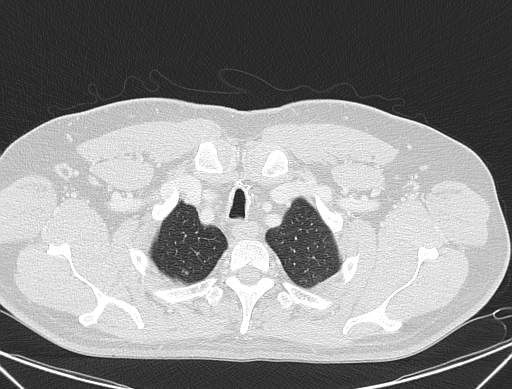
Chest CT with intravenous contrast, transverse slice, lung window (level -500, width 1500 HU).
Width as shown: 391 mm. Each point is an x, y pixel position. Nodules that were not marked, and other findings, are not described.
- Findings: A pulmonary nodule is seen in the right apical zone, posterior; it measures about 6 x 3 mm on this slice.
- Position: It lies at (183, 271).